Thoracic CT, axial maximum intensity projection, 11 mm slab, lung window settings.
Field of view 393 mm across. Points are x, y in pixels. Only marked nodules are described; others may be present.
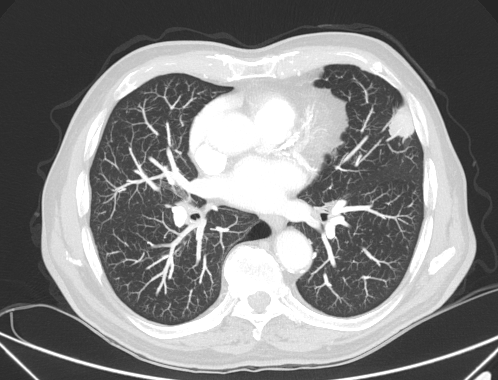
On this image: Solid lung nodule in the mid zone of the left lung, anteriorly, about 30 x 20 mm. It lies at (402, 124).
Impression: Solid lung nodule in the left mid lung, 30 mm.